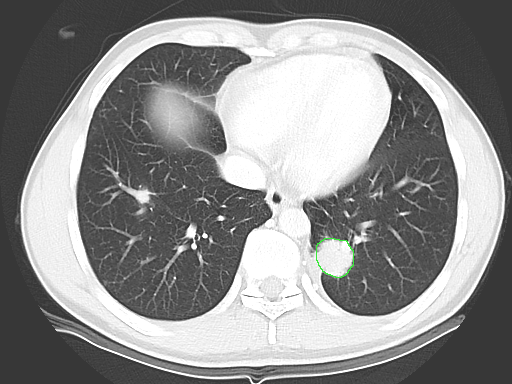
CT of the chest, contrast-enhanced, transverse slice at the level of the lower lung zones, lung window settings.
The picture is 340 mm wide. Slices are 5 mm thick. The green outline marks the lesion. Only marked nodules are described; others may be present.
Findings: Solid pulmonary nodule in the left lower zone, posteriorly, about 27 x 24 mm. It is of uniform soft-tissue density and hides the vessels within it.
Impression: 27 mm solid pulmonary nodule in the left lower lung.